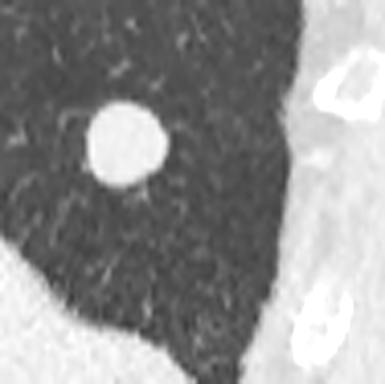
Thoracic CT, sagittal reformat, magnified, lung window settings.
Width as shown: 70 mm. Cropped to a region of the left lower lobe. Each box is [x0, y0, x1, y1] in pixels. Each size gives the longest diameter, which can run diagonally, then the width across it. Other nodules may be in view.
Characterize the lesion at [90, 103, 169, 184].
Solid pulmonary nodule in the left lower lobe, about 1.6 x 1.5 cm. It is dense throughout, with no ground-glass part.